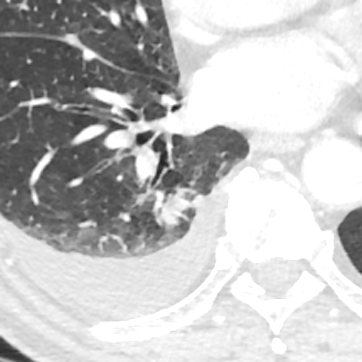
CT of the lungs, series of eight magnified axial images, cranial to caudal, lung window settings.
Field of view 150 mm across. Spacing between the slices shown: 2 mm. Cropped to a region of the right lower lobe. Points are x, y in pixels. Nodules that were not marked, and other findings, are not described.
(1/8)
Solid lung nodule in the right lower lobe, about 1.2 x 0.9 cm.
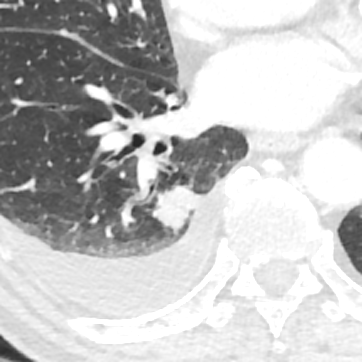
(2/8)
There is a solid lung nodule in the right lower lobe, measuring about 2.1 x 1.6 cm.
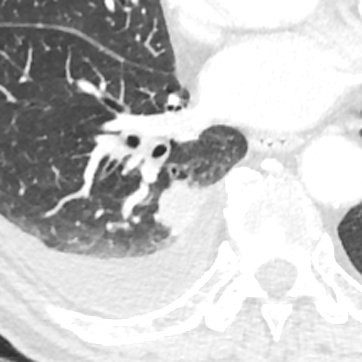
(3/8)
This slice shows a solid lung nodule of about 2.4 x 1.8 cm in the right lower lobe. It is dense throughout, with no ground-glass part.
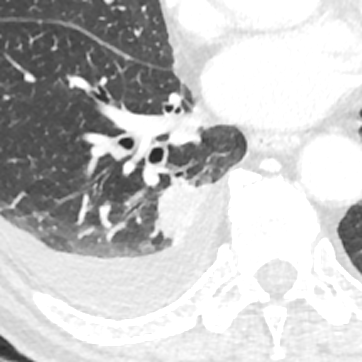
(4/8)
There is a solid lung nodule in the right lower lobe, measuring about 2.8 x 1.8 cm.
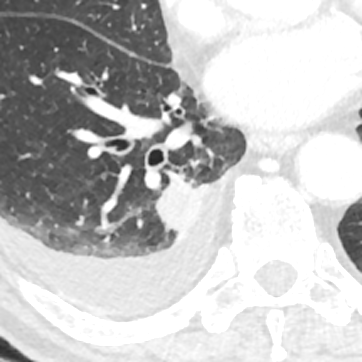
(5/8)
There is a solid lung nodule in the right lower lobe, measuring about 2.6 x 2.2 cm.
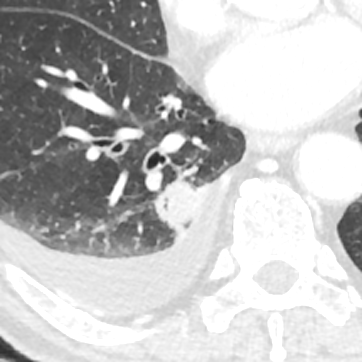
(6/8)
Solid lung nodule in the right lower lobe, about 2.6 x 1.9 cm.
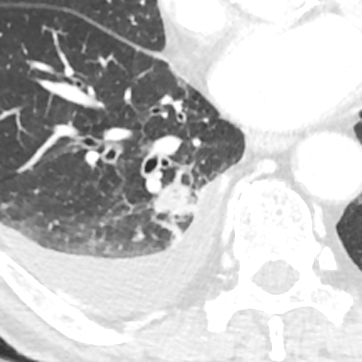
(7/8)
A solid lung nodule is seen in the right lower lobe; it measures about 1.7 x 1.3 cm on this slice.
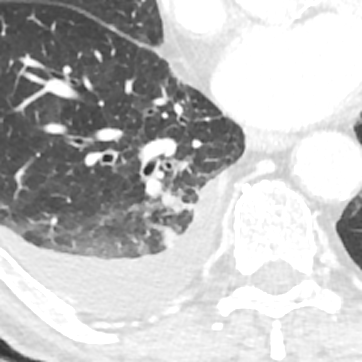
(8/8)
This slice shows a solid lung nodule of about 0.9 x 0.6 cm in the right lower lobe. It lies at (173, 202).
Impression: Solid lung nodule in the right lower lobe, up to 2.8 cm on these images.